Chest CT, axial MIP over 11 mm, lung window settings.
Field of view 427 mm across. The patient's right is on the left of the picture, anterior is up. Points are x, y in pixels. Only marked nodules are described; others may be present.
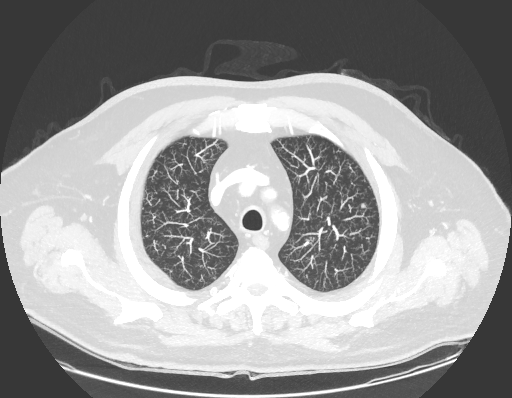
On this image: This projection shows a nodule of about 0.6 x 0.5 cm in the upper zone of the left lung. Location on the image: (363, 206).
Summary: Upper zone of the left lung: nodule, 0.6 cm.